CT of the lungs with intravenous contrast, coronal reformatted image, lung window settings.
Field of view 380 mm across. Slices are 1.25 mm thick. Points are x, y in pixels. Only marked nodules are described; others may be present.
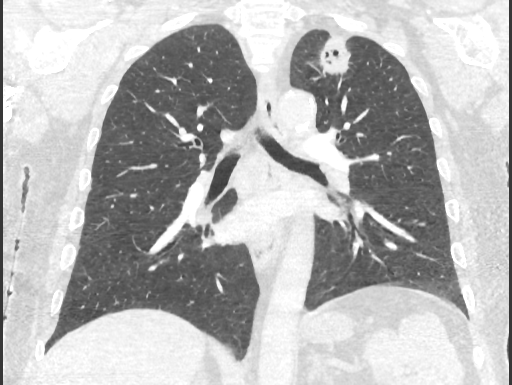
{"findings": "Solid lung mass in the left upper lobe, about 3.5 x 2.9 cm.", "position": "(335, 58).", "impression": "Left upper lobe: solid lung mass, 3.5 cm. A lung mass over 3 cm is treated as cancer until proven otherwise and usually needs PET/CT and tissue sampling."}